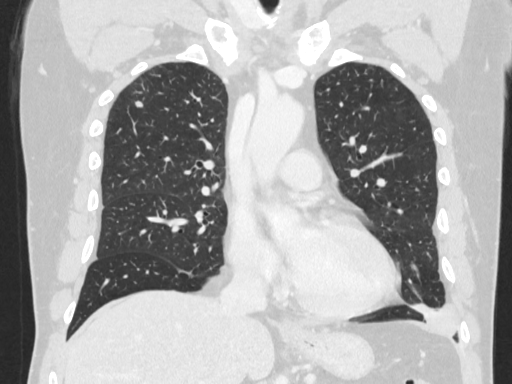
CT of the chest, contrast-enhanced, coronal reconstruction, lung window (level -500, width 1500 HU).
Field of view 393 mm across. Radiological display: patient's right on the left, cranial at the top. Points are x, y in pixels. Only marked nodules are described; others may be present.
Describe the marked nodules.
Two lesions are seen on this plane. (1) 0.4 x 0.4 cm nodule in the right upper lobe, at (139, 104). (2) Solid mass, 3.0 x 2.2 cm, in the left lower lung, at (446, 322).